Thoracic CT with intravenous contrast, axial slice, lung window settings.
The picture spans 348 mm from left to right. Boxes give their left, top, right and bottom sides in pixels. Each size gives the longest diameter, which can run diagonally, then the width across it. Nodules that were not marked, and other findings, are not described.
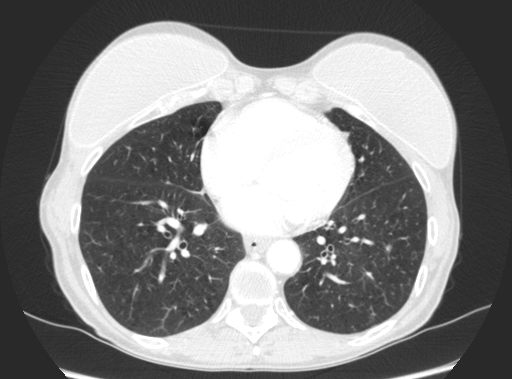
There is a lung nodule in the left lung, anteriorly, measuring about 5 mm. Its bounding box is left=343, top=132, right=350, bottom=139.